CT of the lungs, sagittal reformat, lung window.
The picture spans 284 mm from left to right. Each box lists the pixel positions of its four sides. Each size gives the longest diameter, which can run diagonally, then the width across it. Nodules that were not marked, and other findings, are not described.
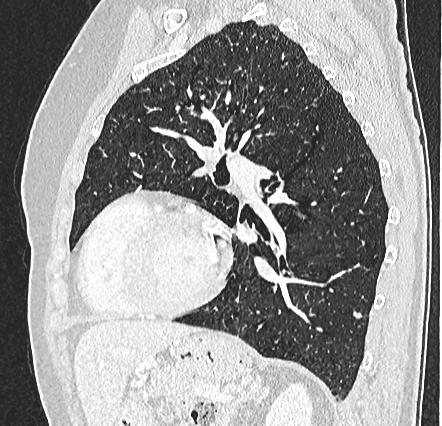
There is a solid nodule in the lower lobe, posteriorly, measuring about 5 mm. It is of uniform soft-tissue density and hides the vessels within it. Position: left=354, top=313, right=362, bottom=319.